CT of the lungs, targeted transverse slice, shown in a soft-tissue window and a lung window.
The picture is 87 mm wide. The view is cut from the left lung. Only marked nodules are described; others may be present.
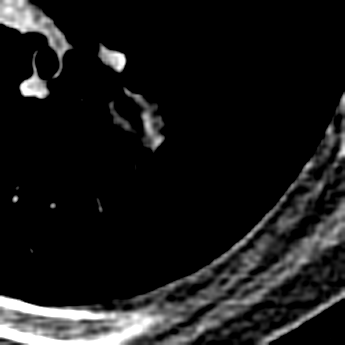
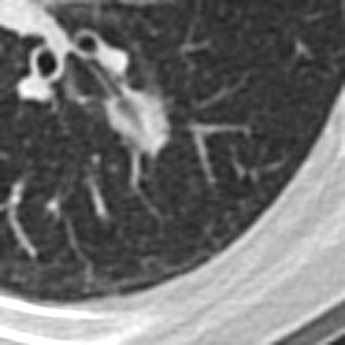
On this image: Solid lesion in the left lung, surrounded by aerated lung, about 19 by 15 mm.
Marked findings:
Solid lesion in the left lung, 19 mm.